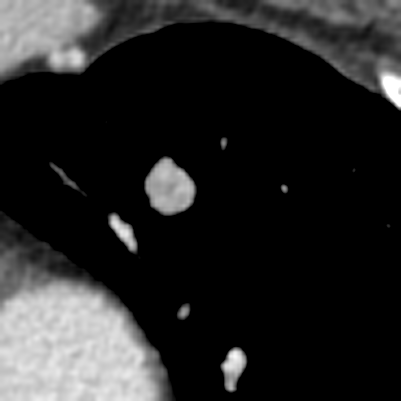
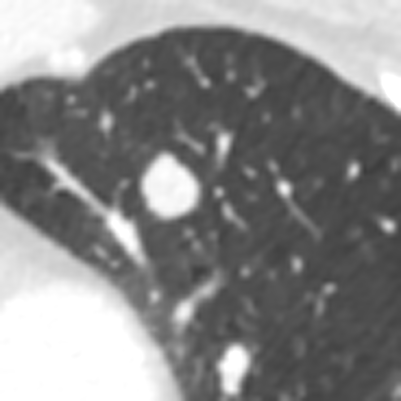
CT of the lungs, several views of one nodule.
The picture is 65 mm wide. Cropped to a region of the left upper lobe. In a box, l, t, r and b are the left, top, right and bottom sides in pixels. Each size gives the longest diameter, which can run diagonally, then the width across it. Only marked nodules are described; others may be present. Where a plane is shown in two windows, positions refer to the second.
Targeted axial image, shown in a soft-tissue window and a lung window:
A solid nodule is seen in the left upper lobe, surrounded by aerated lung; it measures about 1.2 x 1.0 cm on this slice. It is dense throughout, with no ground-glass part. On the soft-tissue window it remains visible, about 80 HU. Its bounding box is l=140, t=150, r=204, b=221.
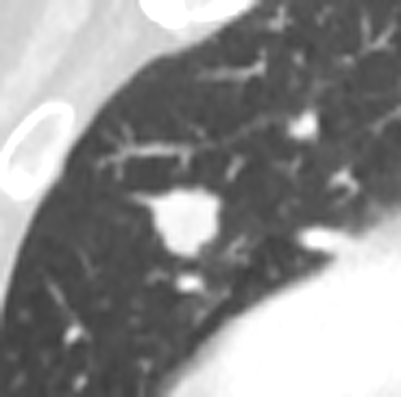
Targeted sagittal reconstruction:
There is a solid nodule in the left upper lobe, measuring about 1.2 x 1.2 cm. Its bounding box is l=152, t=192, r=221, b=253.
IMPRESSION: Solid nodule in the left upper lobe. It has a volume of about 600 mm³ and a craniocaudal extent of 10 mm.